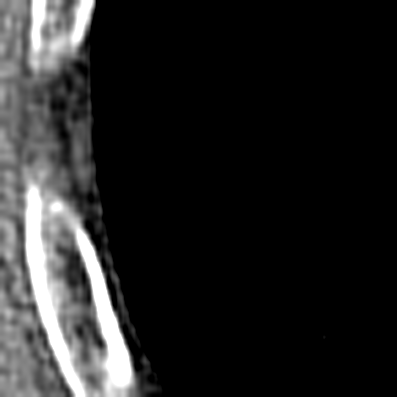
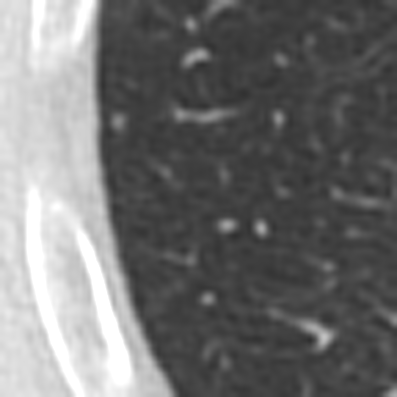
CT of the lungs, enlarged axial slice, shown in a soft-tissue window and a lung window.
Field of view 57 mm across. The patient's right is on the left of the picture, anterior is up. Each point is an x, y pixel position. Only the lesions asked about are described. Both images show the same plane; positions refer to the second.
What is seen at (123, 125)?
Nodule in the lung, peripheral, about 3 mm.